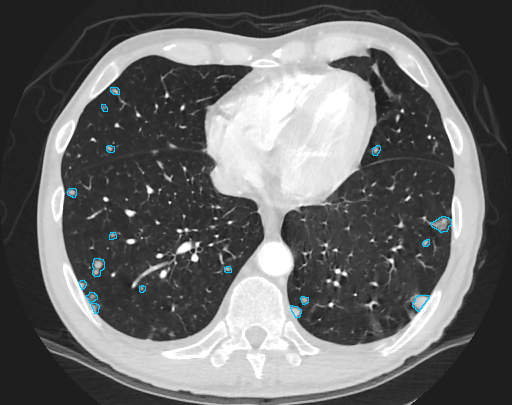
Thoracic CT with intravenous contrast, axial slice, lung window (level -450, width 1500 HU).
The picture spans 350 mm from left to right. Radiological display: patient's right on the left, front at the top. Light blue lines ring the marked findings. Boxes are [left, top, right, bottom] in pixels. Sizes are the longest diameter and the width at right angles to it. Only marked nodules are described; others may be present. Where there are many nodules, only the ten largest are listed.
FINDINGS: Numerous pulmonary nodules are seen on this slice. (1) Pulmonary nodule, 5 mm, in the right lower zone, peripheral, within [68, 189, 75, 196]. (2) 6 mm pulmonary nodule in the right lower zone, posteriorly, abutting the pleura, within [87, 293, 96, 301]. (3) 6 by 4 mm pulmonary nodule in the lower zone of the right lung, posterior, against the costal pleura, within [92, 304, 98, 312]. (4) Pulmonary nodule, 12 by 8 mm, in the lower zone of the right lung, posteriorly, within [93, 259, 103, 275]. (5) 5 mm pulmonary nodule in the lower zone of the right lung, away from the chest wall, within [107, 146, 113, 151]. (6) Pulmonary nodule, 6 by 4 mm, in the right lower lung, anterior, subpleural, within [111, 88, 118, 93]. (7) 9 by 5 mm pulmonary nodule in the basal zone of the left lung, posterior, within [291, 306, 300, 316]. (8) 6 by 4 mm pulmonary nodule in the left basal zone, within [373, 146, 379, 154]. (9) Pulmonary nodule, 12 by 8 mm, in the basal zone of the left lung, posterior, within [413, 296, 428, 310]. (10) Solid pulmonary nodule, 13 by 10 mm, in the basal zone of the left lung, within [432, 217, 450, 231].
Conclusion: Multiple pulmonary nodules in both lungs, up to 13 mm here.